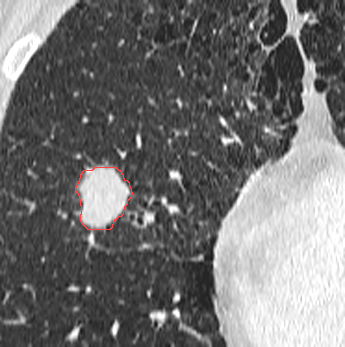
Chest CT, magnified coronal reconstruction, lung window (level -500, width 1500 HU).
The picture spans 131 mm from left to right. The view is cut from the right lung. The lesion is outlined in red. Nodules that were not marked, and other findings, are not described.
A solid mass is seen in the right lung; it measures about 24 x 20 mm on this plane.